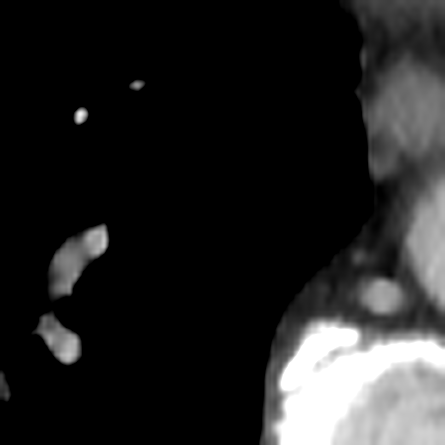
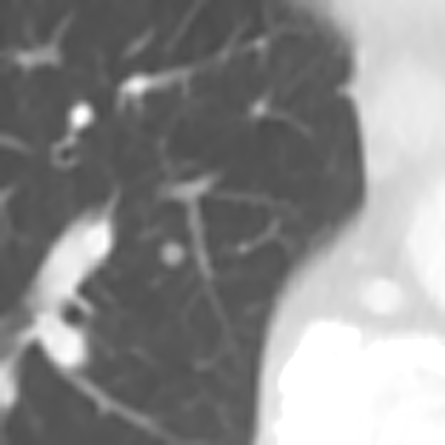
CT of the lungs, enlarged axial image, mediastinal window, then lung window.
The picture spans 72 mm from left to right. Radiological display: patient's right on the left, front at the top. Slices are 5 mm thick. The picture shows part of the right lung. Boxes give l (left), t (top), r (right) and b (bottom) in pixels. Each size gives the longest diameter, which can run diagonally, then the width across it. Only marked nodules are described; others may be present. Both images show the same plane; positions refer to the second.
On this image: There is a pulmonary nodule in the right lung, surrounded by aerated lung, measuring about 4 mm. It lies within l=165, t=246, r=182, b=267.
IMPRESSION: Right lung: pulmonary nodule, mean diameter 3 mm.